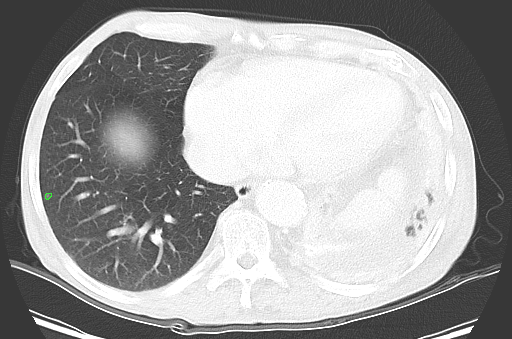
Chest CT, contrast-enhanced, axial slice, lung window.
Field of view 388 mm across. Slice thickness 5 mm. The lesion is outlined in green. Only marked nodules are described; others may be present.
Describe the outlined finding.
This slice shows a lung nodule of about 0.4 x 0.3 cm in the right lung, close to the pleura.